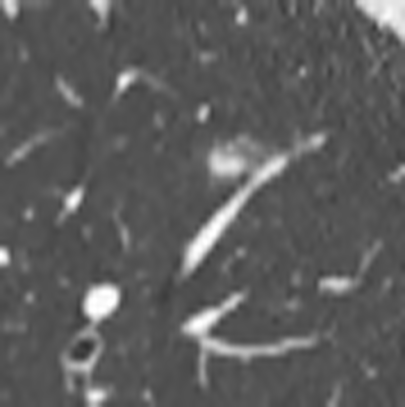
CT of the chest, targeted sagittal reconstruction, lung window settings.
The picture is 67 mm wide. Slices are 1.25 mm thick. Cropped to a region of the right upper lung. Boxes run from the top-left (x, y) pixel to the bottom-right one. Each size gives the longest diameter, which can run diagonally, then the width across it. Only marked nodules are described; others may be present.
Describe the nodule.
A part-solid lung nodule is seen in the right upper zone; it measures about 9 by 7 mm on this plane.
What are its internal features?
A solid component lies within ground-glass opacity.
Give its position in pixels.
Location on the image: (210, 151) to (261, 180).